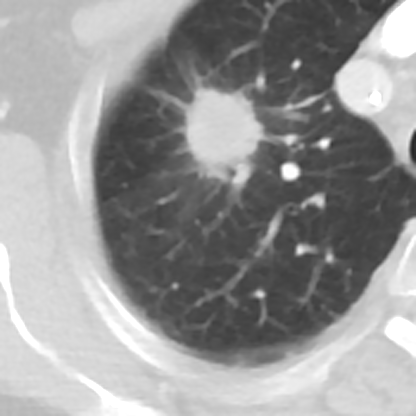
CT of the lungs, magnified axial image, lung window.
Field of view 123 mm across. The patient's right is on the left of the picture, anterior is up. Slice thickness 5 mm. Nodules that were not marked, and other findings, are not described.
FINDINGS: Solid nodule in the lung, about 24 x 22 mm.
Summary: Solid nodule in the lung, 24 mm.